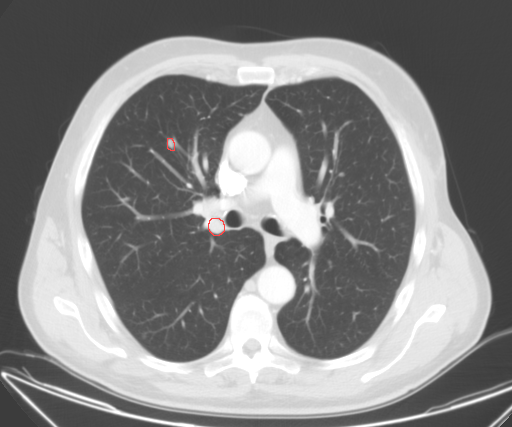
Thoracic CT, axial image at the level of the middle lung zones, lung window settings.
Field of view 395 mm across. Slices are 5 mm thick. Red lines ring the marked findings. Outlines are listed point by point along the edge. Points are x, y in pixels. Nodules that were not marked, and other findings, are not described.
FINDINGS: There are two pulmonary nodules on this slice. (1) 9 by 5 mm nodule in the right mid lung, anterior, surrounded by aerated lung, at (170, 143). (2) Solid lesion, 13 by 11 mm, in the mid zone of the right lung, outline 212,219 210,221 209,228 214,234 218,234 223,230 222,222 218,219.
Conclusion: Multiple pulmonary nodules in the right lung, up to 13 mm here.